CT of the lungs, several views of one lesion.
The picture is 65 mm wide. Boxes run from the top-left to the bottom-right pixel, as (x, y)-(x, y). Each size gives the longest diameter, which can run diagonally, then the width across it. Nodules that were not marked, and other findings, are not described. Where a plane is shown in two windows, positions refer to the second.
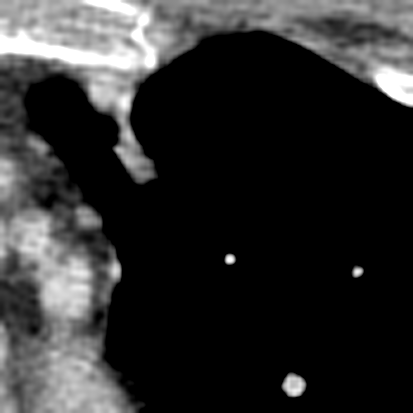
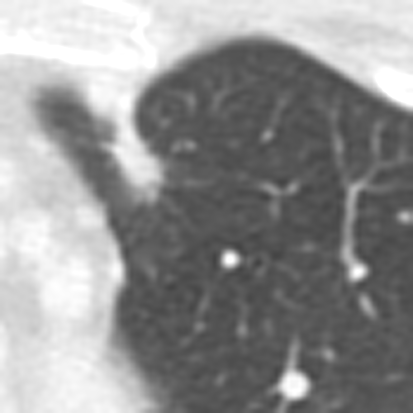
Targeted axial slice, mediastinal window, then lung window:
Lesion in the lung, about 14 by 9 mm. Position: (109, 114)-(170, 203).
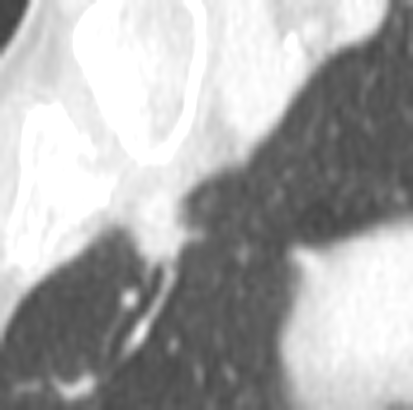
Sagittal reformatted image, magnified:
This plane shows two pulmonary nodules. (1) 4 by 2 mm nodule, within (76, 373)-(99, 383). (2) 11 by 8 mm lesion, within (128, 221)-(196, 270).
Summary: These slices show multiple nodules.